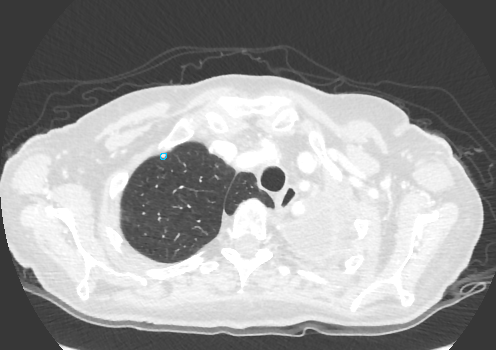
Chest CT, contrast-enhanced, transverse slice, lung window (level -600, width 1500 HU).
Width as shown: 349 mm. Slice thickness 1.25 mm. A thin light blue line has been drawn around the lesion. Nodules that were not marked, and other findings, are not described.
This slice shows a pulmonary nodule of about 4 mm in the right lung, anterior, abutting the pleura.